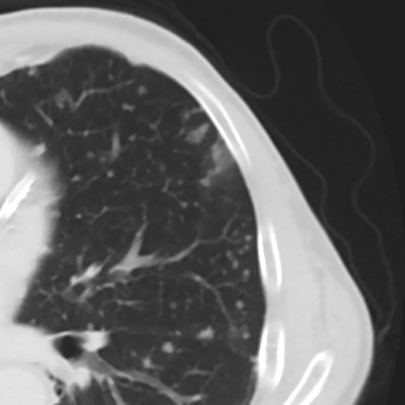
CT of the lungs, targeted transverse slice, lung window settings.
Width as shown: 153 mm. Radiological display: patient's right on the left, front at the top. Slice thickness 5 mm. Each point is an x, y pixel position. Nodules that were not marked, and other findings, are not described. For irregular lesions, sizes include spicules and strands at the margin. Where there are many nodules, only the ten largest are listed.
Description: At least 12 nodules are seen on this slice. (1) 4 mm nodule, at (35, 71). (2) 6 mm nodule, at (62, 97). (3) 3 mm nodule, close to the pleura, at (144, 90). (4) 4 mm nodule, surrounded by aerated lung, at (148, 363). (5) 5 mm nodule, away from the chest wall, at (168, 349). (6) Nodule, 10 x 7 mm, at (196, 135). (7) 6 x 4 mm nodule, surrounded by aerated lung, at (207, 334). (8) Irregular nodule or cluster of touching nodules, 19 x 10 mm, at (223, 158). (9) 15 x 4 mm elongated opacity, in contact with the chest wall pleura, at (248, 243). (10) 4 mm nodule, at (246, 274).
Impression: Multiple pulmonary nodules, up to 19 mm here.